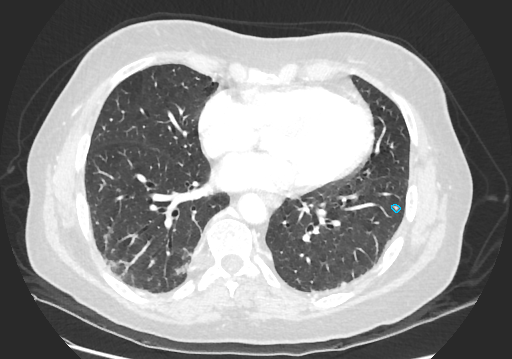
CT of the chest, transverse slice through the lower lungs, lung window.
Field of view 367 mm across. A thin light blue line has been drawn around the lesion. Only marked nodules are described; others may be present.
A lung nodule is seen in the left lower lobe, peripheral; it measures about 0.5 x 0.4 cm on this slice.